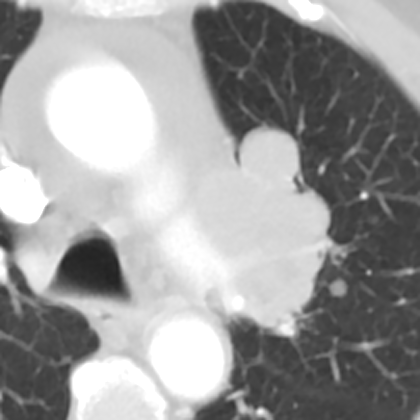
CT of the chest, enlarged axial slice, lung window.
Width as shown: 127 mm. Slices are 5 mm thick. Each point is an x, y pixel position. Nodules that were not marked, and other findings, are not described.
On this image: This slice shows two pulmonary lesions. (1) Solid mass, 5.9 x 3.6 cm, abutting the mediastinal or hilar structures, at (274, 235). (2) Nodule, 0.7 x 0.6 cm, away from the chest wall, at (339, 288).
Impression: Multiple pulmonary lesions, up to 5.9 cm here.